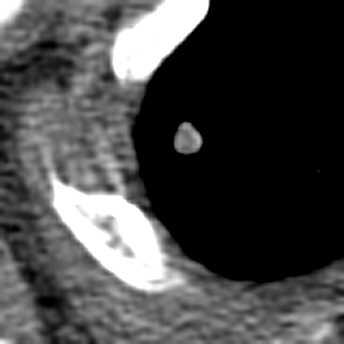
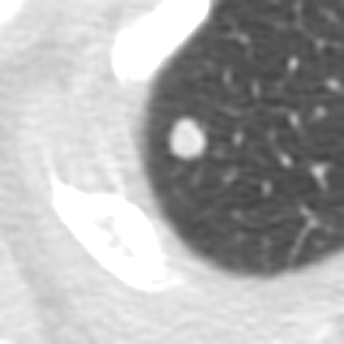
Chest CT, axial image, magnified, mediastinal window, then lung window.
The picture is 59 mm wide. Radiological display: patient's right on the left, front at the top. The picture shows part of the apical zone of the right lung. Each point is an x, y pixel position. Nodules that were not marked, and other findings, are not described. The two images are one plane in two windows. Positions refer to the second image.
Findings: Solid lung nodule in the right apical zone, close to the pleura, about 0.8 x 0.6 cm. Position: (188, 138).
Summary: Right apical zone: solid lung nodule, mean diameter 0.7 cm.